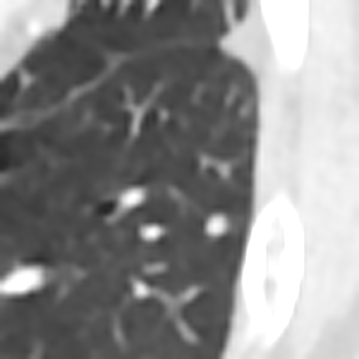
Chest CT, targeted axial slice, lung window (level -550, width 1400 HU).
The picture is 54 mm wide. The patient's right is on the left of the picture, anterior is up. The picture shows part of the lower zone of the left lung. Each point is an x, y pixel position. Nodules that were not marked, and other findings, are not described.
Findings: There is a pulmonary nodule in the lower zone of the left lung, peripheral, measuring about 4 mm. Position: (221, 226).